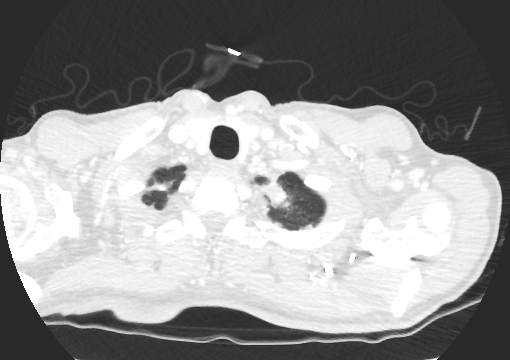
Chest CT, series of seven axial images, cranial to caudal, lung window settings.
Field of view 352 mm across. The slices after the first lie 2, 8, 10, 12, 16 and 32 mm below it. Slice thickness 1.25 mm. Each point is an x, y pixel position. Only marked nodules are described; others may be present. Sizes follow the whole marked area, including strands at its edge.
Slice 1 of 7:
Solid nodule in the left upper lobe, abutting the mediastinal or hilar structures, about 1.9 x 1.6 cm. It is of uniform soft-tissue density and hides the vessels within it. Location on the image: (277, 196).
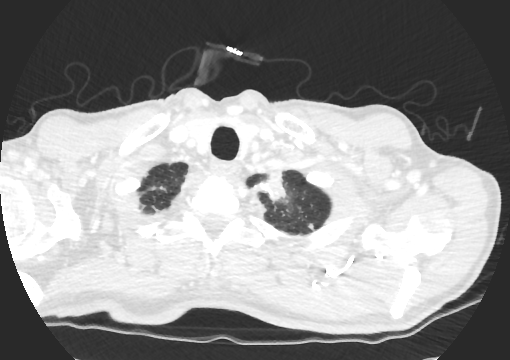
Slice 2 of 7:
Two nodules are seen on this slice. (1) 2.2 x 2.1 cm solid nodule in the left upper lobe, against the mediastinum or hilum, at (273, 186). (2) 0.5 x 0.4 cm nodule in the left upper lobe, at (311, 226).
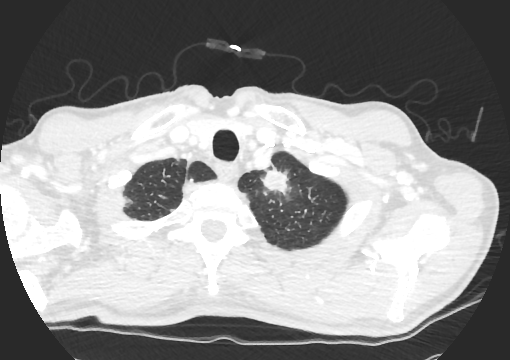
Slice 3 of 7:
This slice shows a solid nodule of about 2.0 x 1.7 cm in the left upper lobe, abutting the mediastinal or hilar structures. Position: (275, 181).
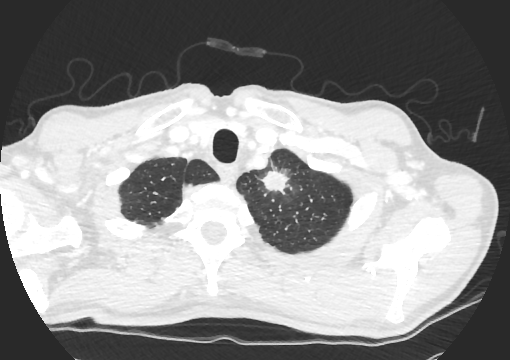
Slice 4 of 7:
Solid nodule in the left upper lobe, about 1.8 x 1.6 cm. Location on the image: (275, 181).
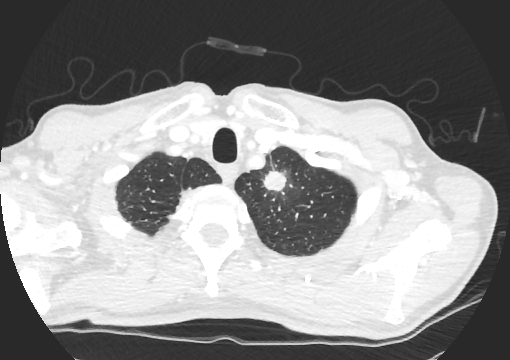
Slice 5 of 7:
Solid nodule in the left upper lobe, about 1.6 x 1.5 cm. It lies at (275, 181).
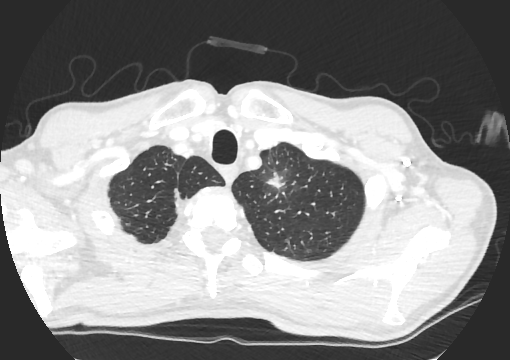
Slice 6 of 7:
There is a solid nodule in the left upper lobe, measuring about 1.3 x 1.0 cm. Location on the image: (275, 182).
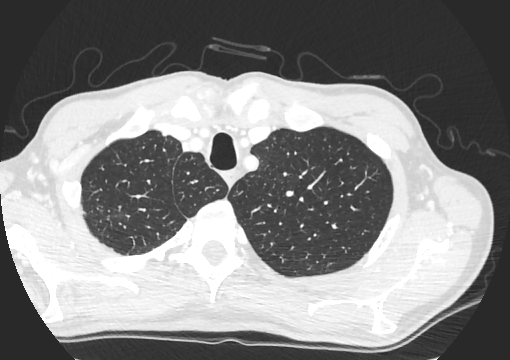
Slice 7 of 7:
No nodule is marked on this slice.
Summary: Two nodules are seen on these slices in the left lung.